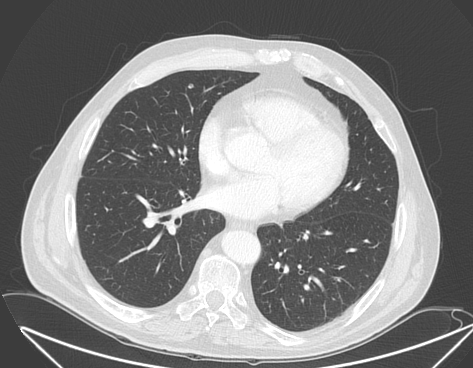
CT of the chest, transverse slice, lung window.
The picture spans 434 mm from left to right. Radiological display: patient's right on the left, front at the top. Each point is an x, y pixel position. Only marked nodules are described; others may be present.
On this image: This slice shows a nodule of about 6 x 4 mm in the right lower lung, anteriorly. Position: (191, 86).
Conclusion: Nodule in the lower zone of the right lung, mean diameter 5 mm.